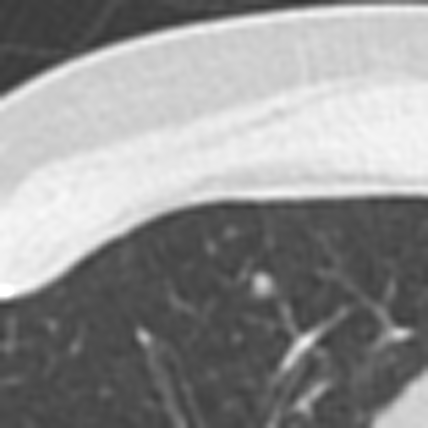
CT of the lungs, three enlarged axial slices from top to bottom, lung window.
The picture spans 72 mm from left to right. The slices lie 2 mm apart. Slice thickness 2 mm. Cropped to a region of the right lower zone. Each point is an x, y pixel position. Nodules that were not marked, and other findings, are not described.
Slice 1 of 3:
There is a pulmonary nodule in the right lower lung, measuring about 5 mm. Position: (265, 286).
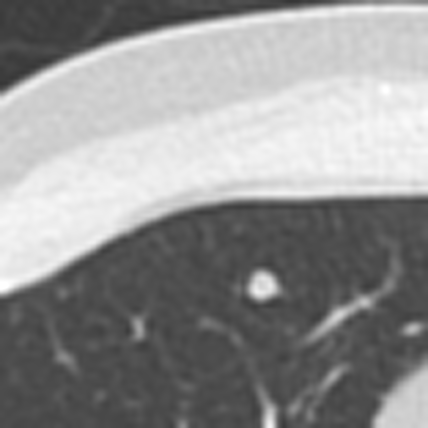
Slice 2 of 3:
Pulmonary nodule in the right lower lung, about 6 mm. Location on the image: (266, 287).
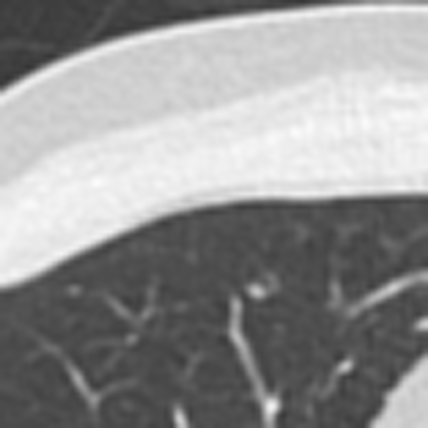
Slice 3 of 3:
There is a pulmonary nodule in the right lower zone, measuring about 3 mm. This slice passes near its lower edge. It lies at (257, 293).
Summary: Pulmonary nodule in the lower zone of the right lung, up to 6 mm on these images.